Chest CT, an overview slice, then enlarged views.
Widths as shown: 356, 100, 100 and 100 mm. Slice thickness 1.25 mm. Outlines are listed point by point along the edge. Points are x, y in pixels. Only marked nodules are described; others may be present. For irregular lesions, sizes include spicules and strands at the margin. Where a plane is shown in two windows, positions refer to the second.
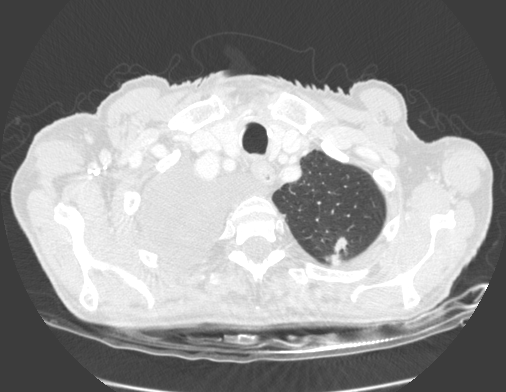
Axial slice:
A solid pulmonary nodule is seen in the left lung, posterior, against the costal pleura; it measures about 23 x 12 mm on this slice. Outline: 343,237 340,238 335,244 334,253 332,255 325,257 327,263 330,266 341,263 339,250 340,249 345,250 345,246 348,243.
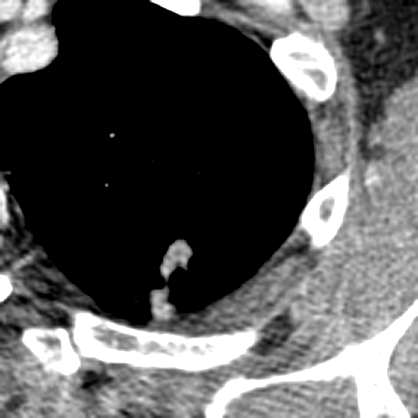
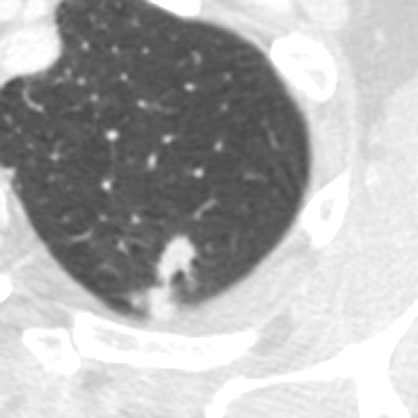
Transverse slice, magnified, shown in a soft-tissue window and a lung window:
There is a lobulated or irregular solid pulmonary nodule in the left lung, in contact with the chest wall pleura, measuring about 23 x 12 mm. On the soft-tissue window it remains visible, about 20 HU. Its edge follows 184,236 174,239 159,257 155,285 130,295 136,314 146,323 174,317 179,311 173,293 173,275 190,275 190,264 198,255.
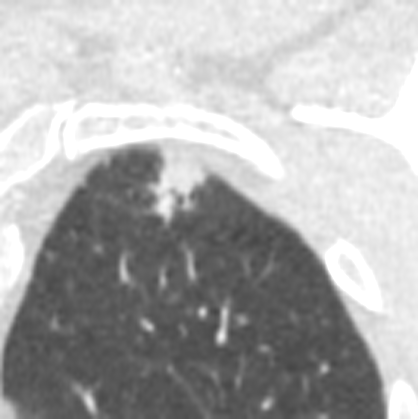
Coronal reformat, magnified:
This plane shows a solid pulmonary nodule of about 16 x 11 mm in the left lung. Outline: 194,157 166,157 164,170 152,185 160,213 167,219 175,209 190,208 189,195 204,182 205,171.
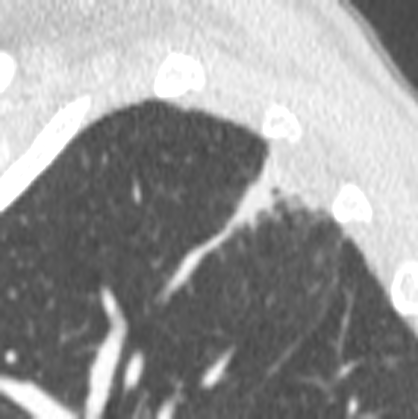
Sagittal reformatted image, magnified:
A solid pulmonary nodule is seen in the left lung; it measures about 20 x 15 mm on this plane. Its edge follows 237,217 268,219 278,212 281,204 287,208 317,208 318,204 296,185 275,158 266,157 264,170 249,187.
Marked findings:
Solid pulmonary nodule in the left lung. It has a volume of about 1.4 mL and a craniocaudal extent of 15 mm.